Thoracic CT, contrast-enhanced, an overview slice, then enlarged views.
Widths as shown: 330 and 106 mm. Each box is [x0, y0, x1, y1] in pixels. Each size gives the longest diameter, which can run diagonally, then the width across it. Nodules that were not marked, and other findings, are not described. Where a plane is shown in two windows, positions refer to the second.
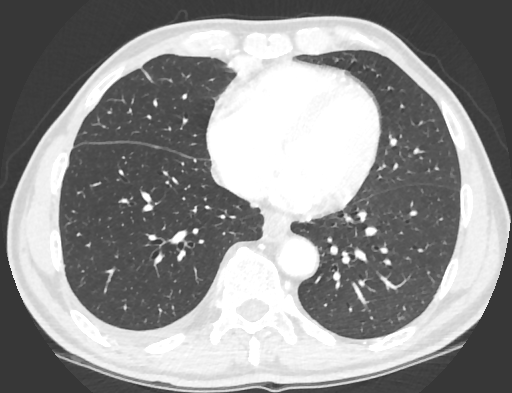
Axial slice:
This slice shows a solid nodule of about 2.1 x 1.5 cm in the lung, anterior. Its bounding box is [230, 55, 262, 77].
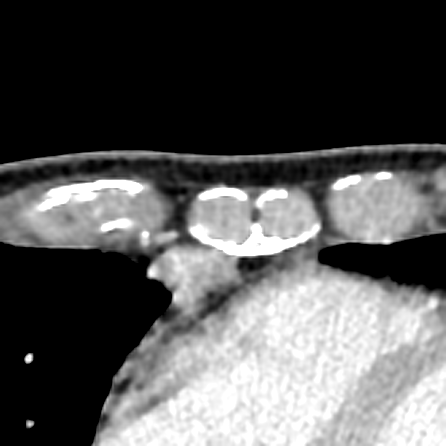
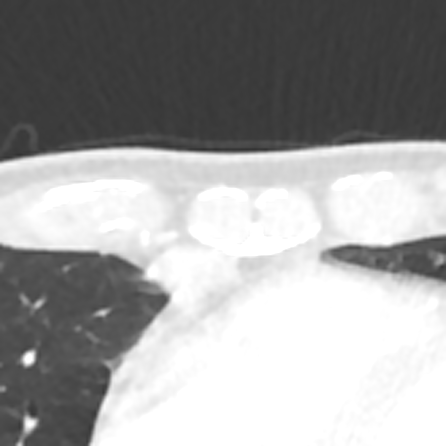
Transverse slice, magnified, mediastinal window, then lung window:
This slice shows an ovoid solid nodule of about 2.1 x 1.5 cm in the lung. It is of soft-tissue attenuation, about 120 HU. It lies within [151, 246, 240, 307].
Impression: Solid nodule in the lung, up to 2.1 cm on these images.